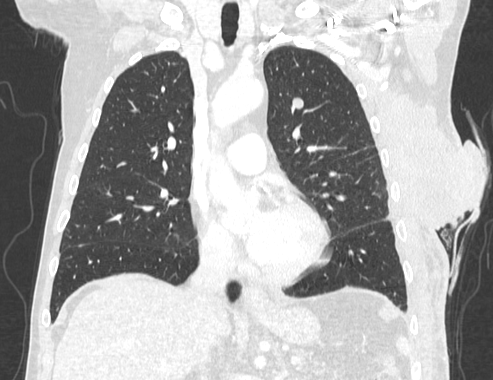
CT of the lungs, contrast-enhanced, coronal reformatted image, lung window.
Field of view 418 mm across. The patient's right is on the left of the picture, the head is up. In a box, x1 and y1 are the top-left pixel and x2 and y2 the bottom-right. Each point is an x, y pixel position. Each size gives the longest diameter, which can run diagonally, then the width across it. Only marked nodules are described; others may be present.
There are two pulmonary nodules on this plane. (1) 4 mm nodule in the lower zone of the right lung, at (80, 246). (2) Solid nodule, 11 x 10 mm, in the left upper lobe, within x1=293 y1=97 x2=303 y2=109.